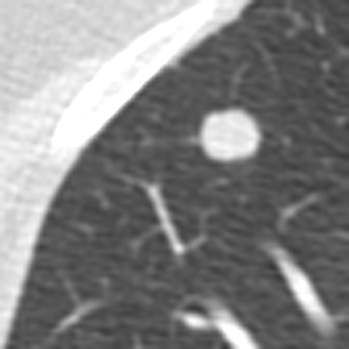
CT of the chest, targeted transverse slice, lung window settings.
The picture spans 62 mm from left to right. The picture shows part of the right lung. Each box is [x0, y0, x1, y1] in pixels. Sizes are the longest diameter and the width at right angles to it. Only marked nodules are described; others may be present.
Description: There is a solid lung nodule in the right lung, measuring about 12 x 11 mm. It is dense throughout, with no ground-glass part. Its bounding box is [204, 108, 261, 161].